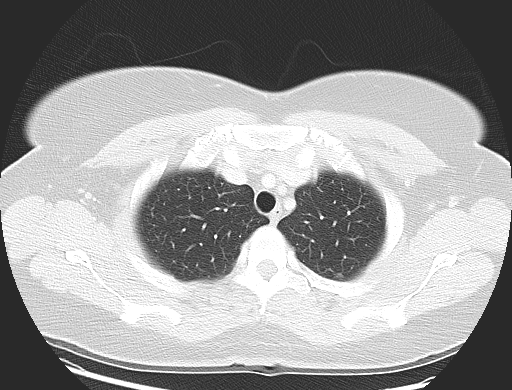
Thoracic CT, contrast-enhanced, transverse slice, lung window.
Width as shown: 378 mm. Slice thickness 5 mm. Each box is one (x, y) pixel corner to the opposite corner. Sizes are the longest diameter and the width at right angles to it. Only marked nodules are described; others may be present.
FINDINGS: A pulmonary nodule is seen in the left upper lobe, posterior, abutting the pleura; it measures about 6 x 4 mm on this slice. It lies within (336, 273) to (344, 277).